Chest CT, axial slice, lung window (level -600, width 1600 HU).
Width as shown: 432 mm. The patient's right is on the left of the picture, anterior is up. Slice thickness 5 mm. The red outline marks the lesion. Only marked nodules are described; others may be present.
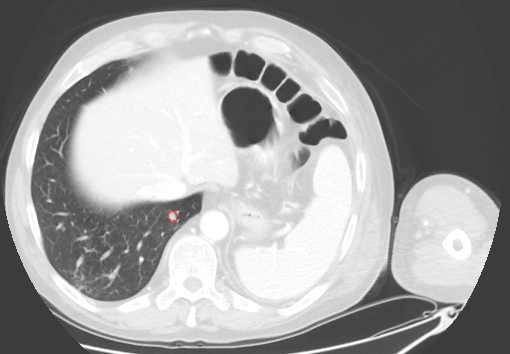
Rounded nodule in the lung, about 7 mm.